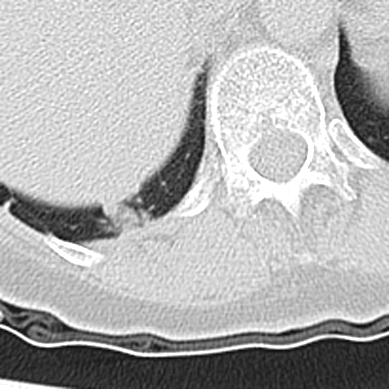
CT of the chest, targeted transverse slice, lung window.
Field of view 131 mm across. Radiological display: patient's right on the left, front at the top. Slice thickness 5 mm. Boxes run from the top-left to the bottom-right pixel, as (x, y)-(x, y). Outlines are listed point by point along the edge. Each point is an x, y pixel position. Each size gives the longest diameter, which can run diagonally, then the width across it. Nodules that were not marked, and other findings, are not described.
Findings: This slice shows two pulmonary nodules. (1) 0.4 x 0.3 cm nodule, in contact with the chest wall pleura, within (4, 201)-(12, 211). (2) Solid nodule, 1.9 x 1.1 cm, outline (153, 216) (141, 205) (126, 199) (104, 210) (99, 227) (110, 232) (125, 231).
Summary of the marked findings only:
Two pulmonary nodules, the largest 1.9 cm on this slice.